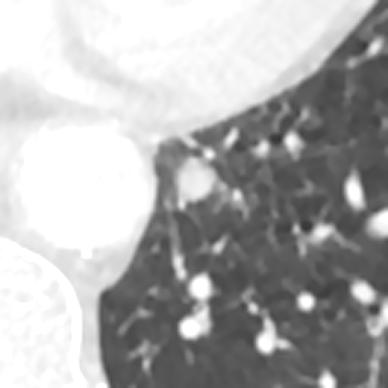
CT of the chest, four enlarged axial slices from top to bottom, lung window (level -600, width 1600 HU).
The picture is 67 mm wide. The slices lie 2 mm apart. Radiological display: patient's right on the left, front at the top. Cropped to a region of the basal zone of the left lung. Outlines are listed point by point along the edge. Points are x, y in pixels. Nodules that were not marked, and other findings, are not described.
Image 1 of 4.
A solid nodule is seen in the left basal zone; it measures about 7 mm on this slice. Its edge follows 189,161 179,180 182,192 204,196 217,174.
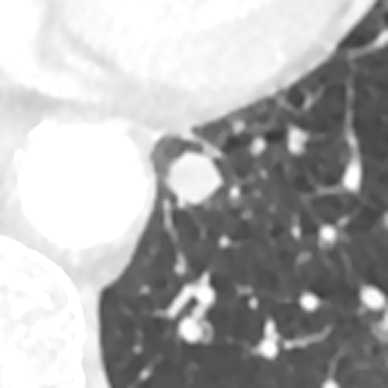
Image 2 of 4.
The nodule measures about 9 mm here. Its outline runs through 189,155 173,171 170,186 177,196 201,202 220,186 220,174 207,158.
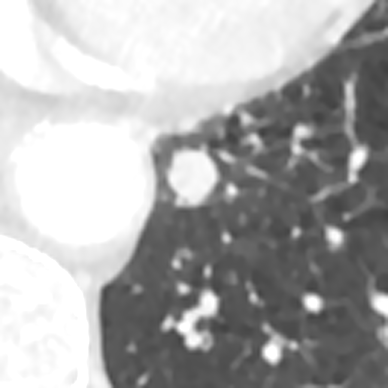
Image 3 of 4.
About 9 mm here. It is of uniform soft-tissue density and hides the vessels within it. Outline: 177,155 170,180 176,192 195,205 211,192 217,174 201,155.
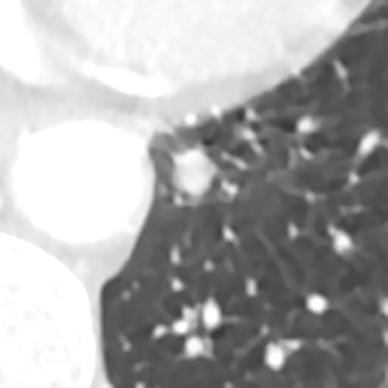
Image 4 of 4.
About 8 mm here. Its edge follows 174,155 173,183 189,193 204,193 217,174 208,156.
Summary: Solid nodule in the basal zone of the left lung. It is 9 mm at its widest and spans 8 mm craniocaudally.